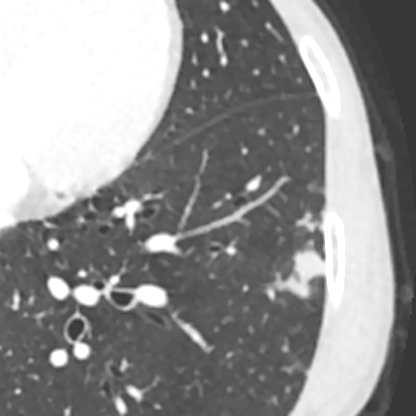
Thoracic CT, series of six enlarged axial images, cranial to caudal, lung window (level -600, width 1500 HU).
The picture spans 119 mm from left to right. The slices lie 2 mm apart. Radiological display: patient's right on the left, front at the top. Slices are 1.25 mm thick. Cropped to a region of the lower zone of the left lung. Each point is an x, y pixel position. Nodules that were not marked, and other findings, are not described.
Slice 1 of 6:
This slice shows a solid pulmonary nodule of about 9 mm in the left lower zone. Position: (310, 266).
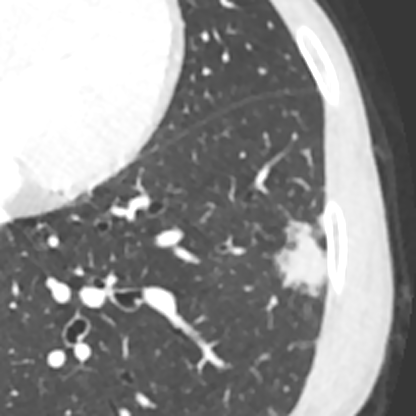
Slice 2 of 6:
This slice shows a solid pulmonary nodule of about 17 by 12 mm in the left lower zone.
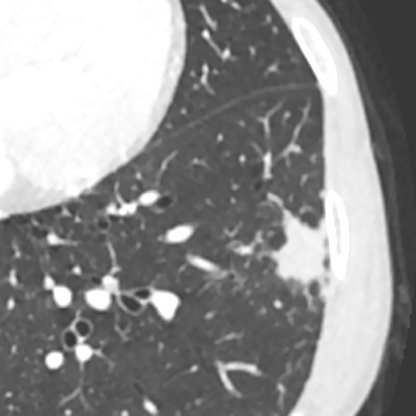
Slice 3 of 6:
This slice shows a solid pulmonary nodule of about 20 by 14 mm in the left lower lung.
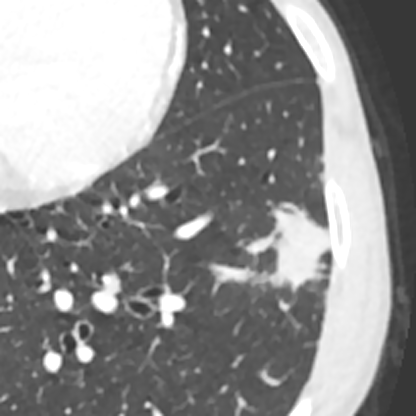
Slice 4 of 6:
This slice shows a solid pulmonary nodule of about 21 by 16 mm in the left lower zone.
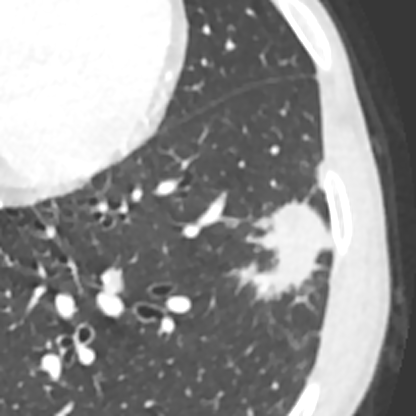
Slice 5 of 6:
Solid pulmonary nodule in the left lower zone, about 24 by 15 mm.
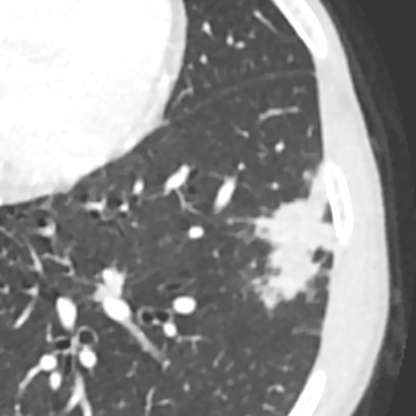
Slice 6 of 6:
There is a solid pulmonary nodule in the left lower lung, measuring about 30 by 16 mm.
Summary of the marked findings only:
Solid pulmonary nodule in the lower zone of the left lung, up to 30 mm on these images.